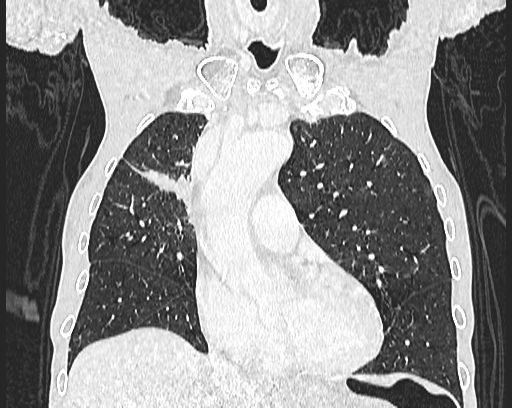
CT of the chest, contrast-enhanced, coronal reconstruction, lung window.
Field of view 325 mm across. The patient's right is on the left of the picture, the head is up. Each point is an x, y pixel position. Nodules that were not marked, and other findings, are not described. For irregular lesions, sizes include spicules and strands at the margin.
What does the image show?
Solid lung mass in the right lung, about 4.3 x 1.5 cm.
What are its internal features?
It is dense throughout, with no ground-glass part.
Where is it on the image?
Position: (183, 188).